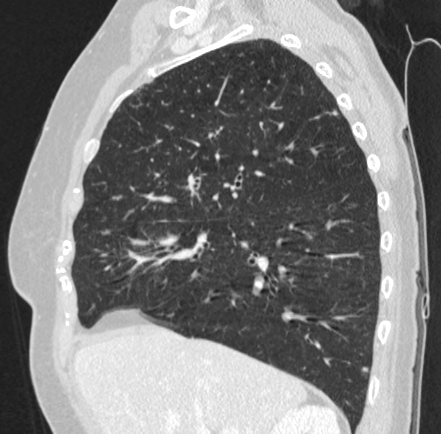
Thoracic CT, contrast-enhanced, sagittal reformat, lung window.
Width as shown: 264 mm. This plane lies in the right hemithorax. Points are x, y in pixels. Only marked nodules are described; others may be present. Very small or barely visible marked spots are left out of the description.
- Findings: A nodule is seen in the upper zone of the right lung, posterior; it measures about 3 mm on this plane.
- Position: (335, 111).
- Impression: Upper zone of the right lung: nodule, 3 mm.